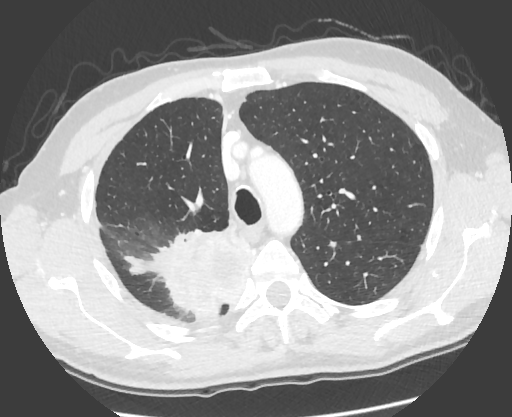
CT of the lungs, axial image, lung window (level -600, width 1600 HU).
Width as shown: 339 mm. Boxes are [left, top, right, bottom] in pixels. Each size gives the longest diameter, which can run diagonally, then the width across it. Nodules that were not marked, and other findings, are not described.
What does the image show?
There is a solid lung mass in the right upper lung, posterior, measuring about 81 by 60 mm.
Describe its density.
It is of uniform soft-tissue density and hides the vessels within it.
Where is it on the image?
Position: [130, 223, 251, 319].